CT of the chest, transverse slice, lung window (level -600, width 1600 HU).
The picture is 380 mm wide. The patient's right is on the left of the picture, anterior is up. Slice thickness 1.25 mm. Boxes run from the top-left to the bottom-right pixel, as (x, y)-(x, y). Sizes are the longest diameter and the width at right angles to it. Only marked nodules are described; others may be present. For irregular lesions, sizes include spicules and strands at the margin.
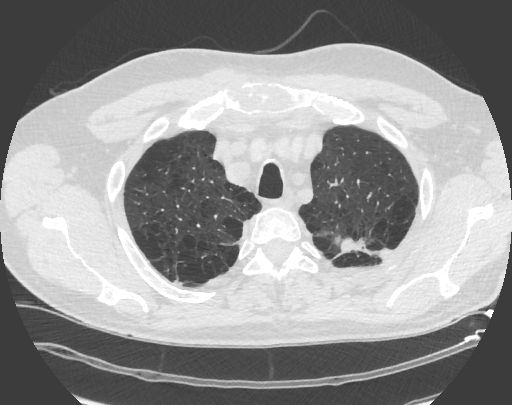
Solid mass in the left lung, posterior, about 29 x 17 mm. Location on the image: (335, 237)-(370, 254).